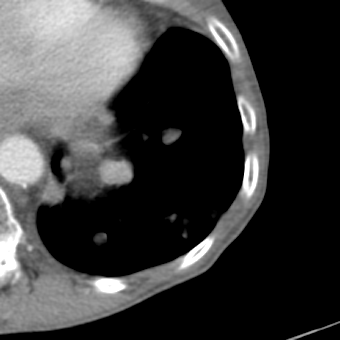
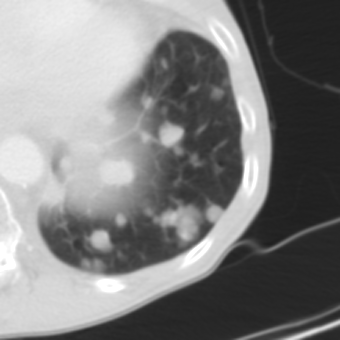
CT of the chest, enlarged axial image, mediastinal window, then lung window.
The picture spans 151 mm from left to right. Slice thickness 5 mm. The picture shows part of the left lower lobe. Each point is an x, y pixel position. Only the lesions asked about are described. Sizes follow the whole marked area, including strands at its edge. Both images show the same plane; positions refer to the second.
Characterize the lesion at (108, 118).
Lung nodule in the left lung, about 6 x 4 mm.
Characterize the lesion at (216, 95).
Lung nodule in the left lung, against the costal pleura, about 9 mm.
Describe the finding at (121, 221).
Lung nodule in the left lung, about 7 mm.